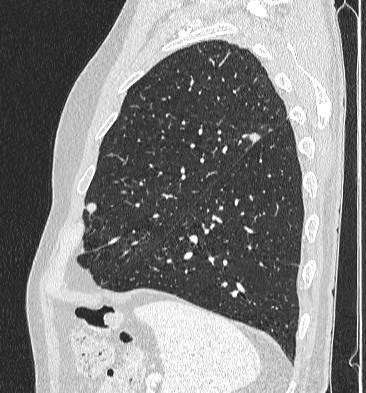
CT of the chest, contrast-enhanced, sagittal reformatted image, lung window settings.
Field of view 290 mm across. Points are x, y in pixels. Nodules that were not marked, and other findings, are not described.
FINDINGS: Two nodules are seen on this plane. (1) Solid nodule, 0.8 x 0.8 cm, in the mid zone, anteriorly, at (91, 206). (2) Solid nodule, 0.9 x 0.7 cm, posteriorly, at (254, 137).
IMPRESSION: Two pulmonary nodules, the largest 0.9 cm on this plane.